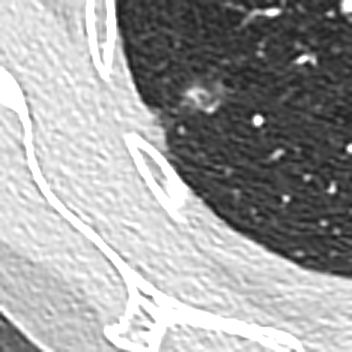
Thoracic CT, five magnified axial slices from top to bottom, lung window.
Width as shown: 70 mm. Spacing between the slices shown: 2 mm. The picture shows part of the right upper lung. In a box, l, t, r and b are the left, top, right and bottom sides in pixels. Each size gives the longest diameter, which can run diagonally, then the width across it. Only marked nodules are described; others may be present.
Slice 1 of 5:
This slice shows a nodule of about 0.7 x 0.7 cm in the upper zone of the right lung. Position: l=188, t=81, r=221, b=113.
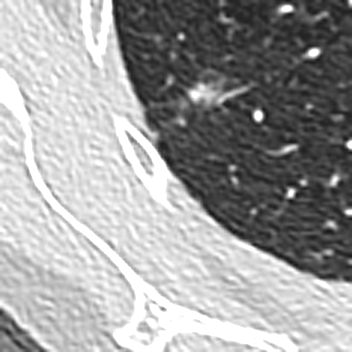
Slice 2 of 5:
There is a nodule in the right upper lung, measuring about 0.8 x 0.6 cm. Its bounding box is l=185, t=78, r=224, b=107.
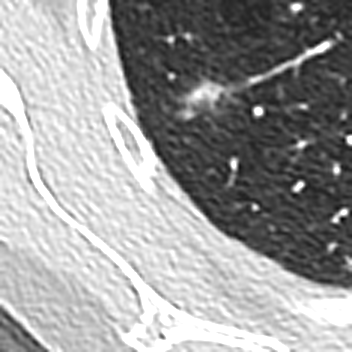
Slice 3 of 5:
There is a nodule in the right upper lung, measuring about 1.1 x 0.5 cm. Position: l=181, t=84, r=227, b=122.
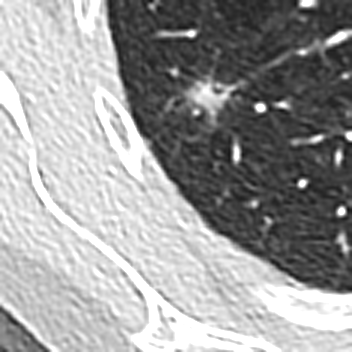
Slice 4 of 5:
A nodule is seen in the right upper lung, subpleural; it measures about 1.1 x 0.8 cm on this slice. Position: l=184, t=82, r=236, b=119.
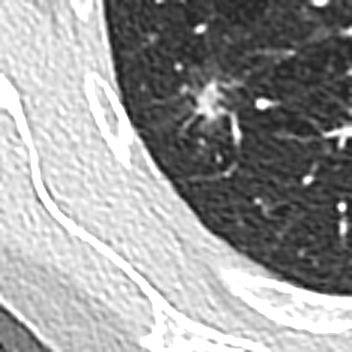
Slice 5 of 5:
There is a nodule in the right upper zone, peripheral, measuring about 0.9 x 0.7 cm. It lies within l=188, t=78, r=222, b=122.
IMPRESSION: Nodule in the right upper lung, up to 1.1 cm on these images.